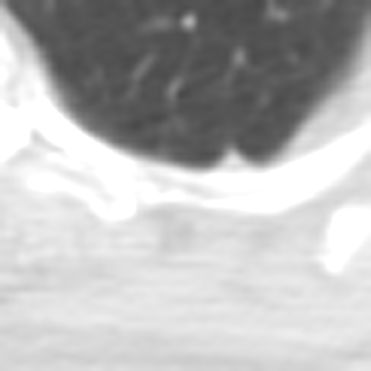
CT of the chest, targeted axial slice, lung window (level -600, width 1600 HU).
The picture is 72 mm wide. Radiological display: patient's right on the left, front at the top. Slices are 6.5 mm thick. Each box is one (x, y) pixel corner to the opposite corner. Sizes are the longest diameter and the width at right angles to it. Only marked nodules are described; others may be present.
On this image: Nodule in the lung, about 6 mm. It lies within (222, 148) to (254, 169).